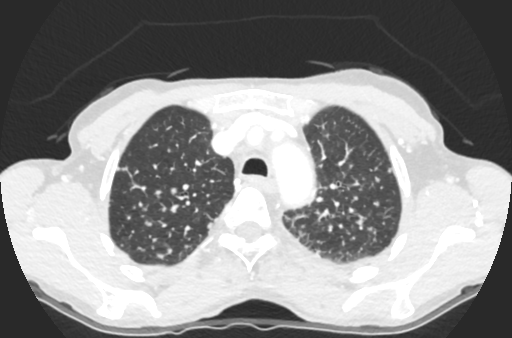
Chest CT with intravenous contrast, transverse slice, lung window.
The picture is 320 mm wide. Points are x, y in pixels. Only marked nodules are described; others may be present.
On this image: This slice shows a nodule of about 5 mm in the right upper lung, surrounded by aerated lung. Position: (174, 191).
Conclusion: 5 mm nodule in the right upper lung.